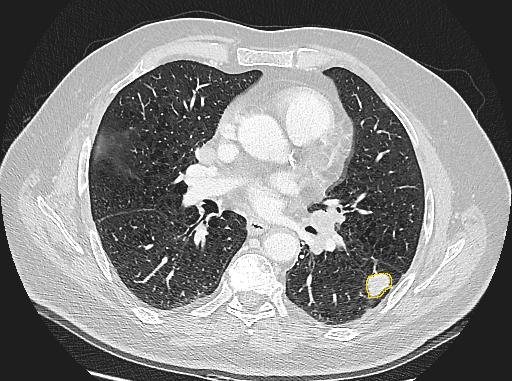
CT of the lungs, contrast-enhanced, transverse slice, lung window.
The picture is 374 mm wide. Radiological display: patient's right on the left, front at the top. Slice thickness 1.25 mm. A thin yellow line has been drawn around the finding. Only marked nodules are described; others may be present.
A solid pulmonary nodule is seen in the left mid lung, posteriorly, abutting the pleura; it measures about 2.1 x 1.6 cm on this slice. It is of uniform soft-tissue density and hides the vessels within it.